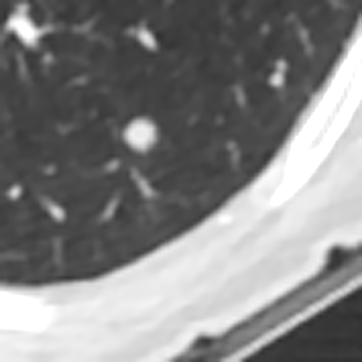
CT of the lungs, axial image, magnified, lung window.
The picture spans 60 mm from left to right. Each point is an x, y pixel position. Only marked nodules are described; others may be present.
{"findings": "This slice shows a solid nodule of about 0.4 x 0.3 cm in the lung. This slice passes near its lower edge.", "position": "(140, 137)."}